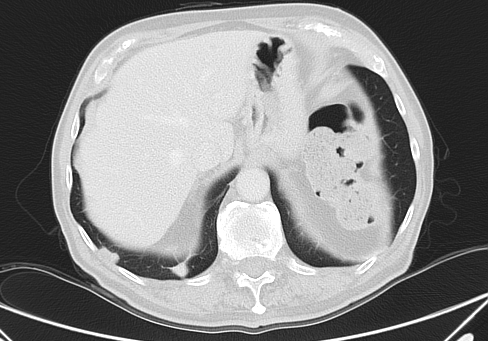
CT of the chest, contrast-enhanced, axial slice, lung window.
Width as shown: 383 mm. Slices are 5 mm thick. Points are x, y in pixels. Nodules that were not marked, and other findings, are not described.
- Findings: This slice shows two pulmonary nodules. (1) Lung nodule, 17 x 7 mm, in the right lower zone, posteriorly, in contact with the chest wall pleura, at (112, 256). (2) 14 x 12 mm lung nodule in the right lower lung, posteriorly, at (181, 270).
- Impression: Two pulmonary nodules in the right lung, the largest 17 mm on this slice.